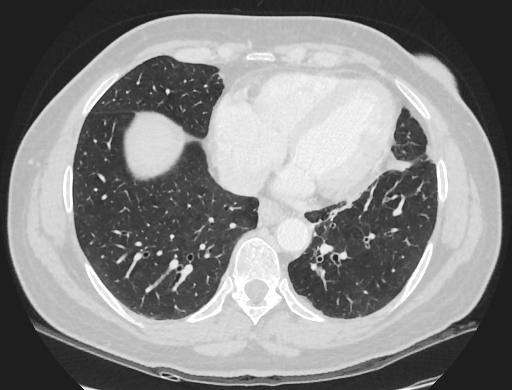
Thoracic CT, axial slice, lung window.
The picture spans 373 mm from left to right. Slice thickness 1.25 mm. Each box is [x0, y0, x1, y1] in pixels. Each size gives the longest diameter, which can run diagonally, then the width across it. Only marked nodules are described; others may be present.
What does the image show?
Solid nodule in the left lower zone, about 19 by 15 mm.
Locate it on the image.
Position: [387, 154, 412, 172].